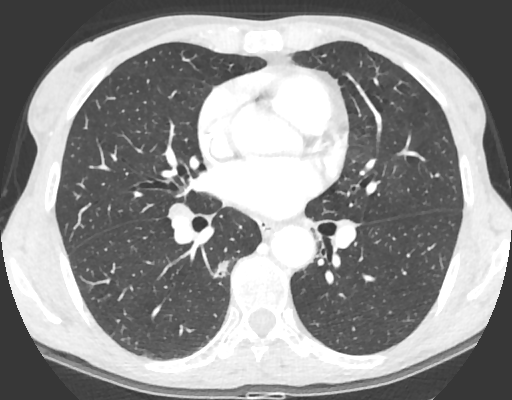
CT of the lungs, axial slice through the mid lungs, lung window settings.
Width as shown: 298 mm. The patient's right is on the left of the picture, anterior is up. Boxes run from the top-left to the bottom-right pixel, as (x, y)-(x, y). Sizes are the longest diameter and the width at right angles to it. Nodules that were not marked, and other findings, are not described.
Description: This slice shows a nodule of about 8 x 6 mm in the right mid zone. Location on the image: (219, 262)-(229, 271).